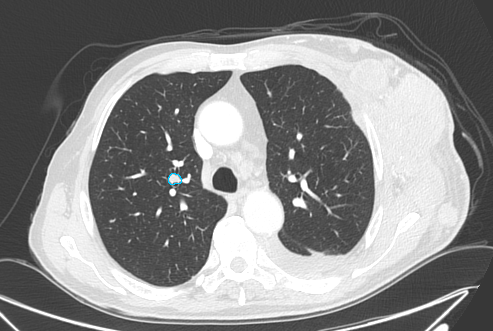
Thoracic CT with intravenous contrast, axial slice, lung window settings.
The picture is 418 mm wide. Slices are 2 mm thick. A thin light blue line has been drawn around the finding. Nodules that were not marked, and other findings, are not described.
- Findings: A solid lesion is seen in the right upper zone, away from the chest wall; it measures about 1.0 x 0.8 cm on this slice.
- Appearance: It is dense throughout, with no ground-glass part.